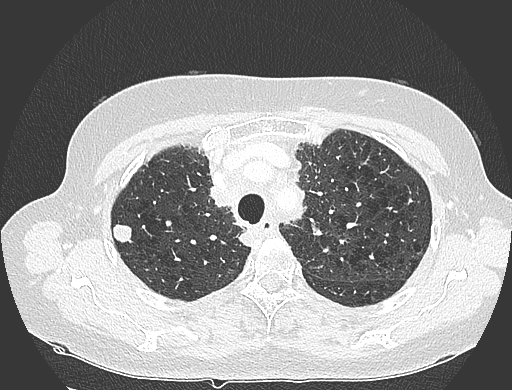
CT of the chest with intravenous contrast, axial image, lung window.
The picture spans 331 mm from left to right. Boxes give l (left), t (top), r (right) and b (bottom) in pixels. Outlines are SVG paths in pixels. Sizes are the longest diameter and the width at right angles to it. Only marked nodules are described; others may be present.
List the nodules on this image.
Three nodules are seen on this slice. (1) Nodule, 14 by 13 mm, in the right upper zone, abutting the pleura, outline M116 224L113 229V236L119 242L125 243L131 237V228L129 226L127 227Z. (2) 4 mm nodule in the right upper lung, within l=165, t=221, r=171, b=226. (3) 10 by 7 mm nodule in the right upper lung, against the mediastinum or hilum, within l=239, t=233, r=251, b=246.